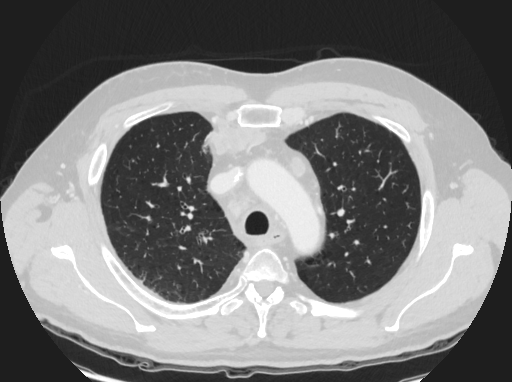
CT of the chest with intravenous contrast, five axial slices from top to bottom, lung window.
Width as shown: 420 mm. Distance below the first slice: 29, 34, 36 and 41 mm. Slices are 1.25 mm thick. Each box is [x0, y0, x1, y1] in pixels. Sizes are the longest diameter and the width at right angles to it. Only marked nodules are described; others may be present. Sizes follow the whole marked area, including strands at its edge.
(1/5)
No marked nodule on this slice.
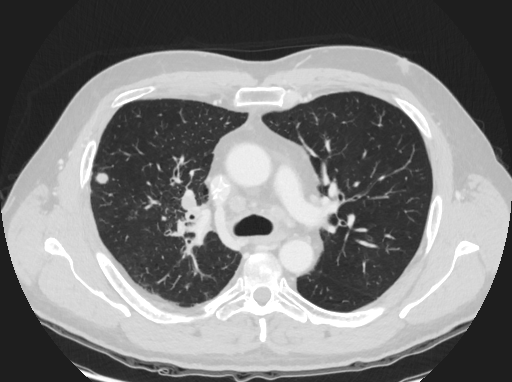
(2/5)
This slice shows two pulmonary nodules. (1) 10 by 7 mm solid pulmonary nodule in the right upper lobe, within [97, 174, 106, 183]. (2) 20 by 11 mm solid mass in the right lung, within [182, 195, 198, 216].
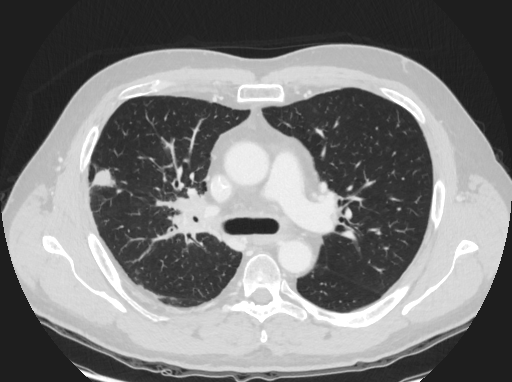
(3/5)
Two lesions are seen on this slice. (1) Solid pulmonary nodule, 16 by 14 mm, in the right upper lobe, within [93, 171, 111, 185]. (2) 47 by 34 mm solid mass in the right lung, within [166, 195, 218, 236].
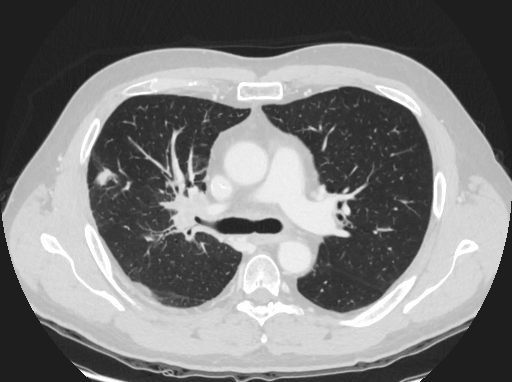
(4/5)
This slice shows two pulmonary lesions. (1) 12 by 10 mm solid pulmonary nodule in the right upper lobe, within [99, 172, 111, 184]. (2) 46 by 34 mm solid mass in the right lung, within [163, 193, 216, 231].
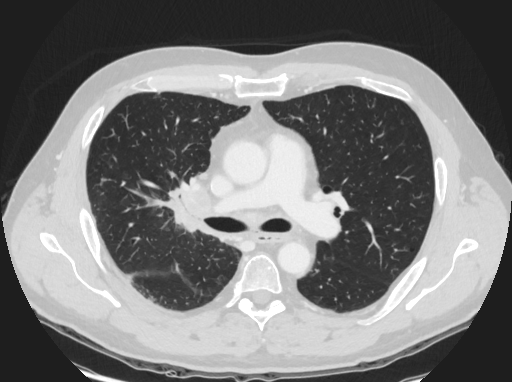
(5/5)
An irregular solid mass is seen in the right lung; it measures about 48 by 40 mm on this slice. It is dense throughout, with no ground-glass part. Location on the image: [166, 179, 215, 233].
Impression: These slices show two lesions in the right lung.